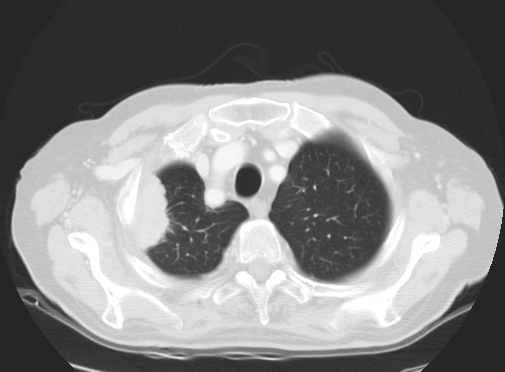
Chest CT, axial slice through the upper lungs, lung window.
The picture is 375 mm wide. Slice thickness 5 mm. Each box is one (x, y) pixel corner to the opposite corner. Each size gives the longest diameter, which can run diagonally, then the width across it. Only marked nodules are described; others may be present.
Solid mass in the right upper lobe, about 58 x 26 mm. Location on the image: (136, 174) to (170, 251).